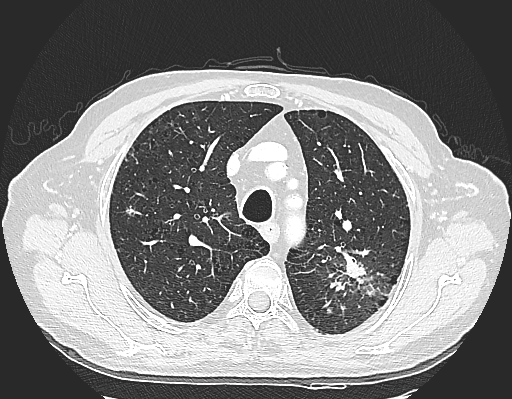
Thoracic CT, contrast-enhanced, whole-chest slice followed by magnified views.
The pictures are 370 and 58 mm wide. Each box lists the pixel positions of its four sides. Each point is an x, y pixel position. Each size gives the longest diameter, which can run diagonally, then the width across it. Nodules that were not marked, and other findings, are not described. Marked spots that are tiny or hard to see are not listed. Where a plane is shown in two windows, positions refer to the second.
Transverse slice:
This slice shows at least two nodules. (1) 0.6 x 0.5 cm nodule in the upper zone of the left lung, posterior, within left=327, top=308, right=334, bottom=314. (2) 0.4 x 0.3 cm nodule in the left upper zone, posteriorly, at (343, 308).
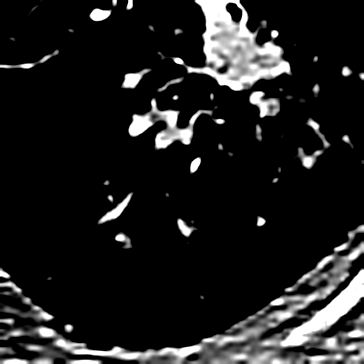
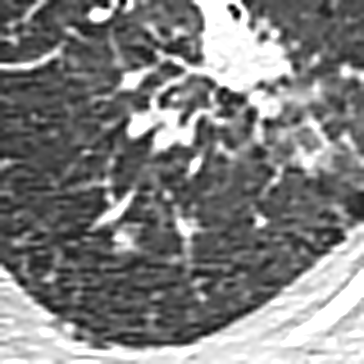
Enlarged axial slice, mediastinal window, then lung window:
At least two nodules are seen on this slice. (1) 0.6 x 0.5 cm nodule, within left=114, top=228, right=149, bottom=258. (2) Nodule, 0.4 x 0.3 cm, within left=178, top=220, right=202, bottom=238.
Conclusion: Two nodules are seen on these slices in the left lung.